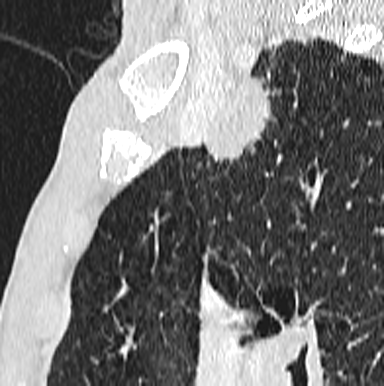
Chest CT, enlarged sagittal reformat, lung window settings.
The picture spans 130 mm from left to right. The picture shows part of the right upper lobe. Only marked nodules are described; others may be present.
- Findings: Solid nodule in the right upper lobe, about 30 by 18 mm.
- Impression: 30 mm solid nodule in the right upper lobe.